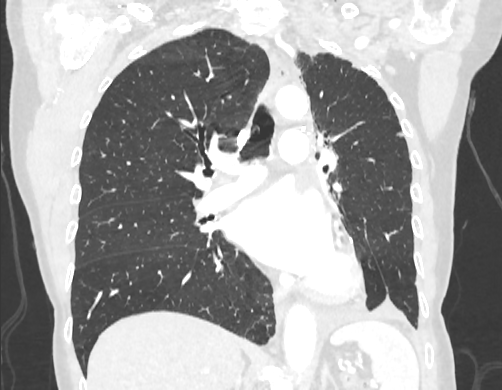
Chest CT, coronal reformatted image, lung window (level -600, width 1500 HU).
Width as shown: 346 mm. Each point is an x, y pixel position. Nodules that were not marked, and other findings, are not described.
Description: Nodule in the upper zone of the left lung, about 0.5 x 0.4 cm. It lies at (400, 133).